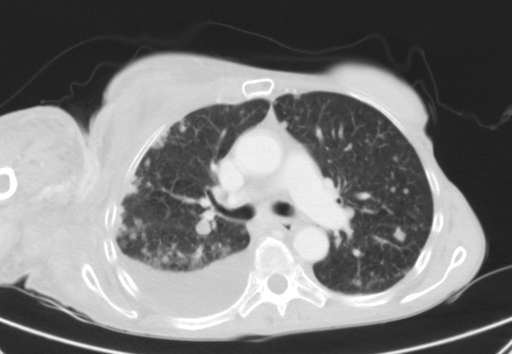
CT of the lungs with intravenous contrast, transverse slice, lung window settings.
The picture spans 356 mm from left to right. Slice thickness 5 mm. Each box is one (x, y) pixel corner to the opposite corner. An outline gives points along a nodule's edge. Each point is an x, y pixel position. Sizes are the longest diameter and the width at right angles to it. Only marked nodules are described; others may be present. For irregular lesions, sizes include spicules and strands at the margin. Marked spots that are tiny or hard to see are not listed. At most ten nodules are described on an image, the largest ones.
FINDINGS: Numerous pulmonary lesions are seen on this slice. (1) 47 by 21 mm irregular mass or group of merging nodules in the right lung, against the costal pleura, outline 143,176 134,175 128,185 118,212 117,238 125,235 134,238 142,227 142,220 137,216 135,226 129,227 122,217 121,204 130,193 137,193. (2) 19 by 7 mm nodule in the right mid zone, anteriorly, outline 171,128 152,145 153,148 161,147 165,144 168,139. (3) 24 by 12 mm irregular nodule or cluster of touching nodules in the right lung, against the costal pleura, within (149, 243) to (176, 267). (4) Nodule, 9 by 5 mm, in the right mid lung, anteriorly, within (179, 120) to (185, 132). (5) Nodule, 9 by 6 mm, in the mid zone of the right lung, posterior, close to the pleura, within (177, 258) to (188, 266). (6) 20 by 11 mm nodule in the right lung, posteriorly, within (189, 244) to (207, 269). (7) Cluster of touching nodules or irregular nodule, 16 by 9 mm, in the right lung, posterior, within (209, 245) to (231, 255). (8) Nodule, 8 by 6 mm, in the left mid zone, anteriorly, in contact with the chest wall pleura, within (290, 94) to (301, 100). (9) Nodule, 6 mm, in the left lung, posteriorly, close to the pleura, within (355, 279) to (362, 287). (10) Nodule, 13 by 10 mm, in the left lung, within (393, 226) to (406, 243).
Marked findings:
Multiple pulmonary lesions in both lungs, up to 47 mm here.